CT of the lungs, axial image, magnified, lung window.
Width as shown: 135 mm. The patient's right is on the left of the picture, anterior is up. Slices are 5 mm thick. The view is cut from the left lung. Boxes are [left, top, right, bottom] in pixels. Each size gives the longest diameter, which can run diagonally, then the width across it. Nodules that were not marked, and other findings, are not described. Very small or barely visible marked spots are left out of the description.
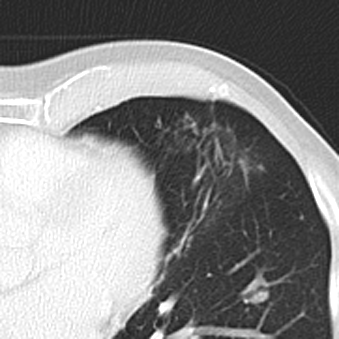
Description: This slice shows at least two nodules. (1) Irregular nodule or cluster of touching nodules, 12 x 4 mm, in the left lung, within [202, 122, 232, 134]. (2) Nodule, 10 x 5 mm, in the left lung, surrounded by aerated lung, within [246, 292, 270, 304].
Impression: Multiple pulmonary nodules, up to 12 mm here.